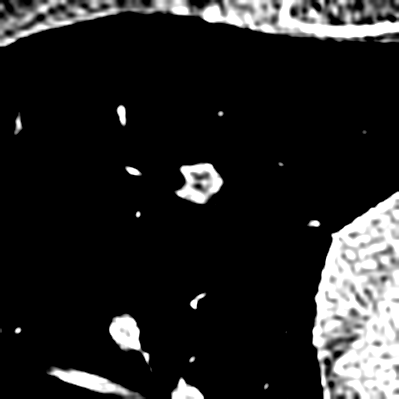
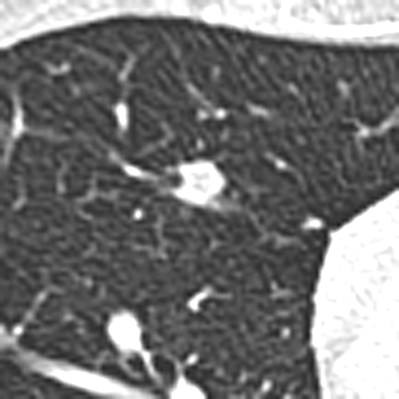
Chest CT, targeted transverse slice, mediastinal window, then lung window.
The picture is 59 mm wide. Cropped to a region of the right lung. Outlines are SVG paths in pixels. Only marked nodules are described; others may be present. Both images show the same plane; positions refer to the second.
On this image: This slice shows a solid nodule of about 8 mm in the right lung, surrounded by aerated lung. It is of uniform soft-tissue density and hides the vessels within it. Outline: M196 162L180 173L176 195L211 205L226 191L227 178L221 167Z.
Impression: Solid nodule in the right lung, 7 mm in average diameter.